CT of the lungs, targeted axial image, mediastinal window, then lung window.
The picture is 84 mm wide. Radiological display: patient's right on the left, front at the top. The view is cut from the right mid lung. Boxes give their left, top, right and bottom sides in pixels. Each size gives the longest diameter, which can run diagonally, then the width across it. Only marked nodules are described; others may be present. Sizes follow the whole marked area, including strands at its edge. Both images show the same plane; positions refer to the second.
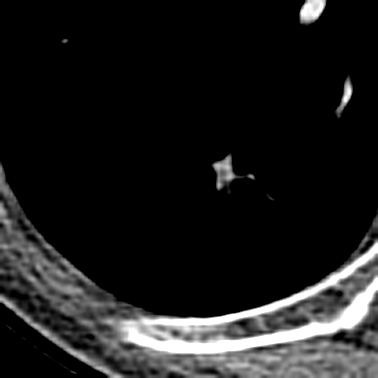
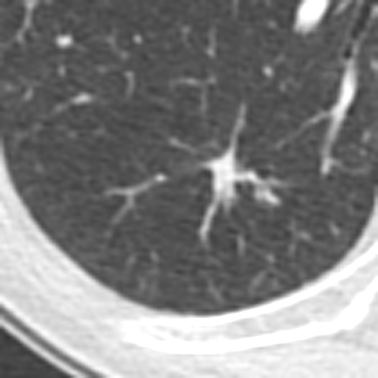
Findings: This slice shows an irregular nodule or cluster of touching nodules of about 1.7 x 1.2 cm in the right mid zone, away from the chest wall. Position: left=205, top=151, right=271, bottom=201.